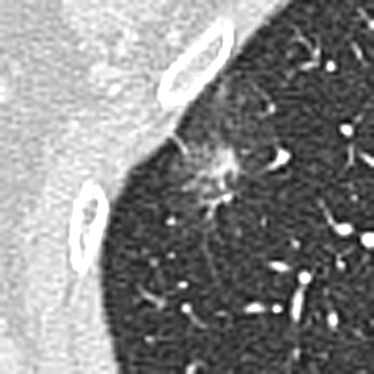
CT of the chest, targeted axial image, lung window (level -500, width 1500 HU).
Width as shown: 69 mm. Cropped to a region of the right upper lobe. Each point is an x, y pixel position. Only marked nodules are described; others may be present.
This slice shows a solid nodule of about 5 mm in the right upper lobe, close to the pleura. Location on the image: (227, 163).